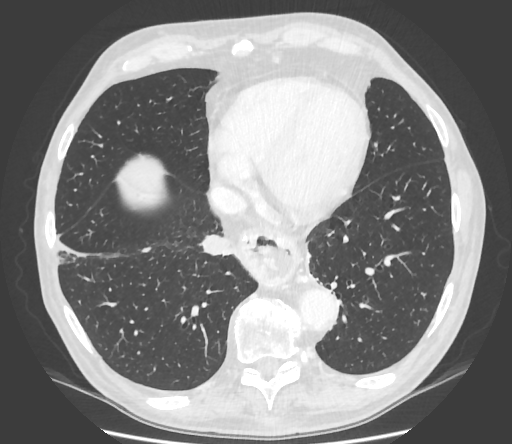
Chest CT, contrast-enhanced, axial slice, lung window (level -600, width 1600 HU).
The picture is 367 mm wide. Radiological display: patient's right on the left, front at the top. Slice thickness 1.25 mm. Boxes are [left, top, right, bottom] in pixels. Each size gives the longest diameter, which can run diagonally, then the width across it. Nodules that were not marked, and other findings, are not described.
There is a solid nodule in the right lower lobe, measuring about 27 x 15 mm. It is of uniform soft-tissue density and hides the vessels within it. Its bounding box is [197, 235, 233, 256].